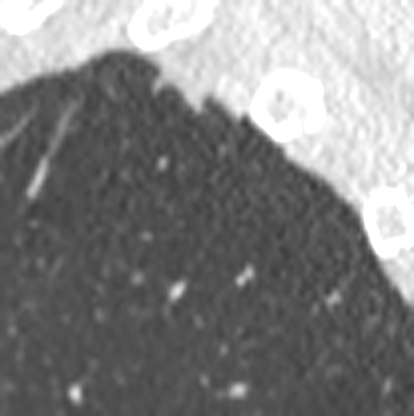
CT of the chest, enlarged sagittal reformatted image, lung window.
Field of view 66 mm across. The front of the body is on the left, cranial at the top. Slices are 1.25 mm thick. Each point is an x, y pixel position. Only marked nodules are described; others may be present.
A nodule is seen in the lung; it measures about 0.3 x 0.2 cm on this plane. It lies at (197, 101).